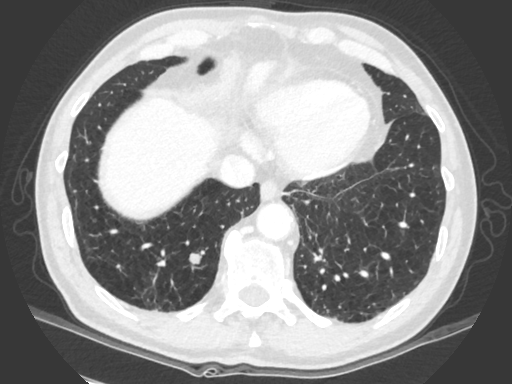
Chest CT with intravenous contrast, whole-chest slice followed by magnified views.
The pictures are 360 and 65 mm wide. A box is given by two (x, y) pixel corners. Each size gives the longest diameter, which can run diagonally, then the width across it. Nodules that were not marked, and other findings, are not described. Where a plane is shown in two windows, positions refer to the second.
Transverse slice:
Solid nodule in the right lower lobe, posterior, surrounded by aerated lung, about 0.7 x 0.6 cm. Its bounding box is (191, 255)-(199, 263).
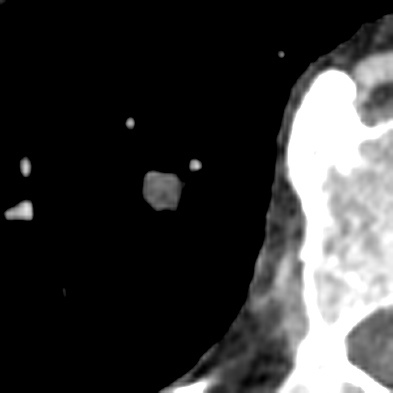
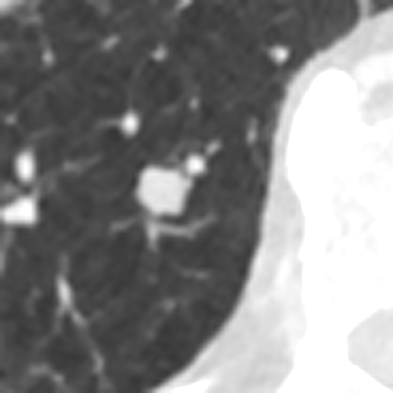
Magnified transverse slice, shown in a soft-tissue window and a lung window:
Solid nodule in the right lower lobe, surrounded by aerated lung, about 0.7 x 0.6 cm. It is of uniform soft-tissue density and hides the vessels within it. Location on the image: (145, 175)-(183, 213).
IMPRESSION: Solid nodule in the right lower lobe, up to 0.7 cm on these images.